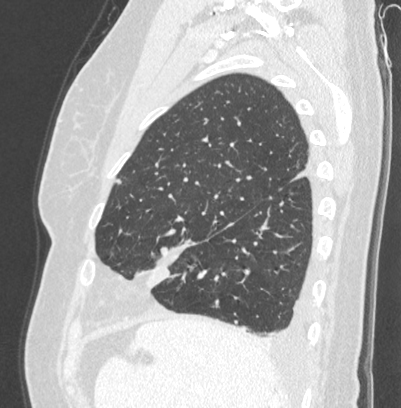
CT of the chest, contrast-enhanced, sagittal reformatted image, lung window (level -600, width 1600 HU).
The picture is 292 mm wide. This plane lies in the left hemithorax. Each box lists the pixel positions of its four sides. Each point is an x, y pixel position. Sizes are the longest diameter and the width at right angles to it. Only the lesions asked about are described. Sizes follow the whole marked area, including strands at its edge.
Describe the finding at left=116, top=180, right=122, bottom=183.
Solid nodule in the mid zone of the left lung, anteriorly, about 5 mm.
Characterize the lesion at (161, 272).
Group of merging nodules or irregular mass in the left lower zone, about 43 x 19 mm.